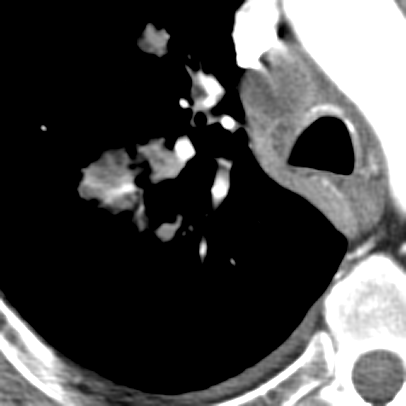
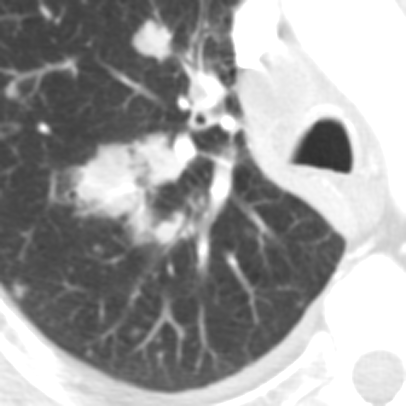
CT of the lungs, axial slice, magnified, mediastinal window, then lung window.
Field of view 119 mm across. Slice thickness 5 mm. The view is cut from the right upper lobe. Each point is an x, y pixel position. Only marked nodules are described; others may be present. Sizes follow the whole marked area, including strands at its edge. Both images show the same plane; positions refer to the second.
On this image: At least four lesions are seen on this slice. (1) 4 mm nodule in the right lung, against the costal pleura, at (18, 289). (2) 34 by 32 mm group of merging nodules or irregular mass in the right upper lobe, surrounded by aerated lung, at (117, 184). (3) Nodule, 12 by 11 mm, in the right lung, surrounded by aerated lung, at (155, 40). (4) Nodule, 10 by 10 mm, in the right lung, against the mediastinum or hilum, at (206, 90).
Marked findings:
Multiple pulmonary lesions, up to 34 mm here.